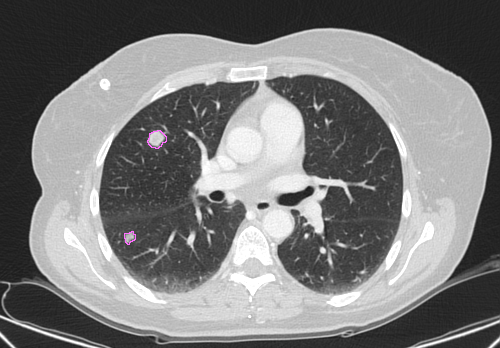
CT of the lungs with intravenous contrast, axial slice, lung window (level -450, width 1500 HU).
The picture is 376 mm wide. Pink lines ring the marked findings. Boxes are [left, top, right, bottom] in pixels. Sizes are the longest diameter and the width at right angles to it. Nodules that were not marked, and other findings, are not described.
- Findings: This slice shows two pulmonary nodules. (1) Solid nodule, 0.9 x 0.8 cm, in the mid zone of the right lung, posterior, within [125, 232, 134, 243]. (2) Solid nodule, 1.4 x 1.2 cm, in the right mid lung, anterior, away from the chest wall, within [148, 131, 165, 147].
- Impression: Two pulmonary nodules in the right lung, the largest 1.4 cm on this slice.